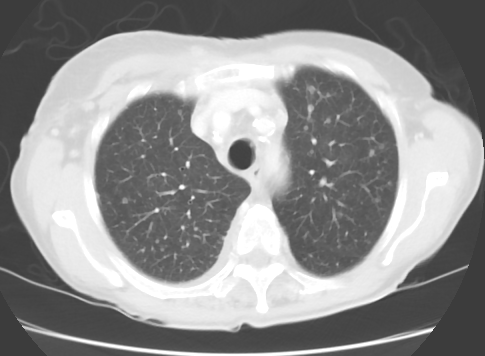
CT of the lungs, contrast-enhanced, axial image, lung window.
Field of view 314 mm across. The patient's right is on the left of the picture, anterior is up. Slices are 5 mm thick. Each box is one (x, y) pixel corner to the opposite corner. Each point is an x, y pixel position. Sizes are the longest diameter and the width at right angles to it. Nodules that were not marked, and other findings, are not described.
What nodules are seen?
This slice shows nine pulmonary nodules. (1) 5 mm lung nodule in the right upper zone, within (121, 197) to (128, 204). (2) 4 mm lung nodule in the upper zone of the right lung, posterior, surrounded by aerated lung, at (157, 241). (3) 3 mm lung nodule in the right upper zone, posteriorly, away from the chest wall, at (163, 249). (4) 5 mm lung nodule in the right upper lung, anteriorly, peripheral, at (181, 110). (5) Lung nodule, 4 mm, in the upper zone of the left lung, anteriorly, away from the chest wall, at (306, 127). (6) Lung nodule, 6 mm, in the upper zone of the left lung, anterior, away from the chest wall, within (308, 104) to (314, 112). (7) 6 mm lung nodule in the left upper zone, anterior, within (309, 86) to (316, 94). (8) Lung nodule, 4 mm, in the upper zone of the left lung, anteriorly, surrounded by aerated lung, within (325, 118) to (331, 123). (9) 5 mm lung nodule in the upper zone of the left lung, within (369, 149) to (375, 154).